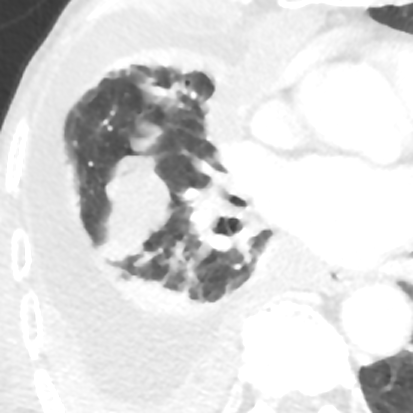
Thoracic CT, enlarged transverse slice, lung window settings.
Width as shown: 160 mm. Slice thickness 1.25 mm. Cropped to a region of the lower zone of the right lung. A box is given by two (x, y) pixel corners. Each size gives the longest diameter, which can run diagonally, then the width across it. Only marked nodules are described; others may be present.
This slice shows a solid lesion of about 43 x 30 mm in the lower zone of the right lung. Location on the image: (99, 159)-(176, 262).